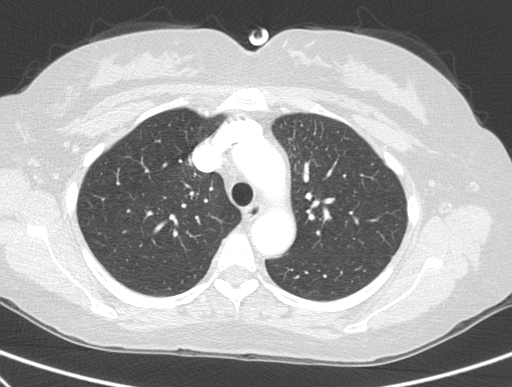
CT of the lungs, contrast-enhanced, series of five axial images, cranial to caudal, lung window.
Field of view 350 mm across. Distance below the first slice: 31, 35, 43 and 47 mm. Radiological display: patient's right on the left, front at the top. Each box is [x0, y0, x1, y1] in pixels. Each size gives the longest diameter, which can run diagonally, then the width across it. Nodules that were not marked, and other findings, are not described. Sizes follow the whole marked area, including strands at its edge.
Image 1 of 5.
No nodule is marked on this slice.
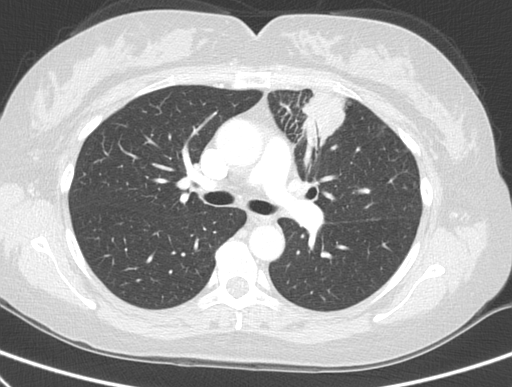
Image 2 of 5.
Solid lung mass in the left lung, anterior, about 3.3 x 2.8 cm. It is of uniform soft-tissue density and hides the vessels within it. Its bounding box is [304, 93, 344, 136].
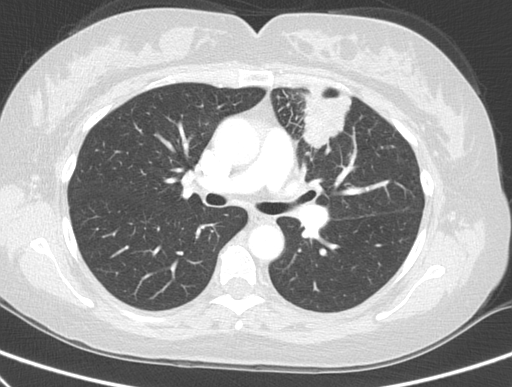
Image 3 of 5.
Solid lung mass in the left lung, anterior, about 4.2 x 3.2 cm. Position: [304, 94, 350, 148].
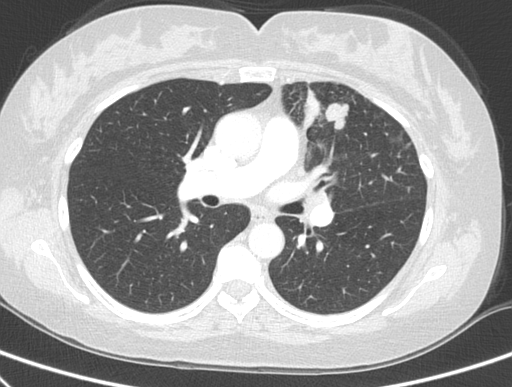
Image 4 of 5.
There are two pulmonary nodules on this slice. (1) 2.7 x 0.9 cm elongated opacity in the left lung, anteriorly, within [303, 90, 318, 129]. (2) Solid lung nodule, 1.7 x 1.6 cm, in the left lung, anterior, within [326, 104, 347, 128].
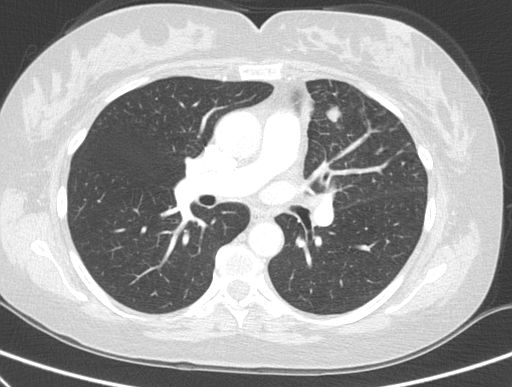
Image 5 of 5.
There is a solid lung nodule in the left lung, anterior, measuring about 1.1 x 1.0 cm. It lies within [327, 107, 340, 122].
Summary: These slices show multiple lesions in the left lung.